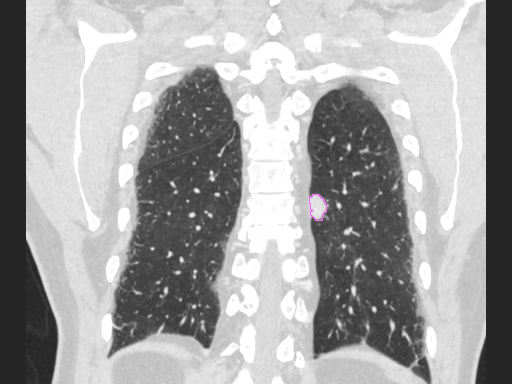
CT of the chest with intravenous contrast, coronal reformatted image, lung window.
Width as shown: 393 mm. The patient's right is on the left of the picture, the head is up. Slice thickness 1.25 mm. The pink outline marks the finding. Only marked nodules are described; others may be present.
- Findings: This plane shows a solid nodule of about 20 x 13 mm in the left mid zone.
- Impression: Left mid lung: solid nodule, 20 mm.